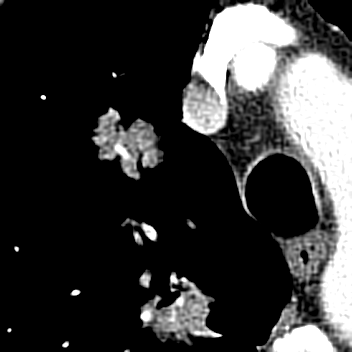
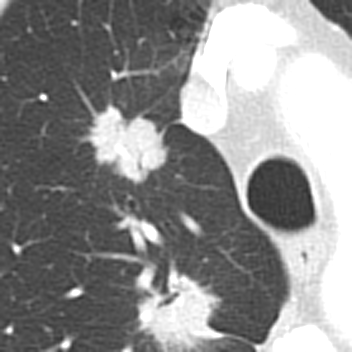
CT of the chest, enlarged axial image, shown in a soft-tissue window and a lung window.
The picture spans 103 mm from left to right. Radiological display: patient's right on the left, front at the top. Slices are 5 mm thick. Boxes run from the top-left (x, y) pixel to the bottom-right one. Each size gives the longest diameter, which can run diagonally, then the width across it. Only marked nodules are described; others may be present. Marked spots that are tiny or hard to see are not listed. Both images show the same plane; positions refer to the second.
Solid nodule in the lung, about 2.4 x 1.9 cm. It is dense throughout, with no ground-glass part. On the soft-tissue window it remains visible, about 30 HU. It lies within (91, 109) to (166, 181).